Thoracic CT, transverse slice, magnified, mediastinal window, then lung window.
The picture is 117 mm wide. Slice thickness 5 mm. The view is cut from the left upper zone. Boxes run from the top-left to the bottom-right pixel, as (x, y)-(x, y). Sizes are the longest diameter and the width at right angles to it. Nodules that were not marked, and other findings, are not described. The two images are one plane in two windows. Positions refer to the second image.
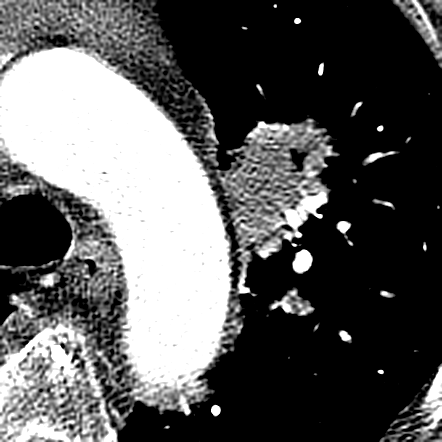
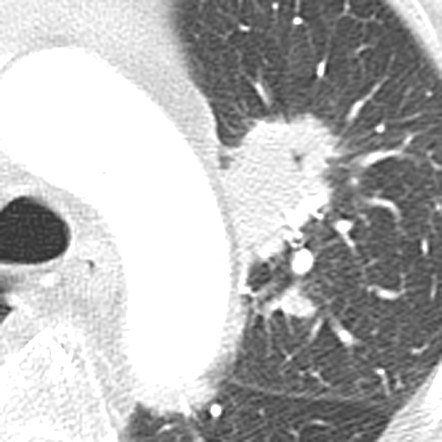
Solid mass in the left upper lung, abutting the mediastinal or hilar structures, about 46 by 31 mm. It is dense throughout, with no ground-glass part. It is of soft-tissue attenuation, about 50 HU. Location on the image: (220, 114)-(343, 274). A lung mass over 3 cm is treated as cancer until proven otherwise and usually needs PET/CT and tissue sampling.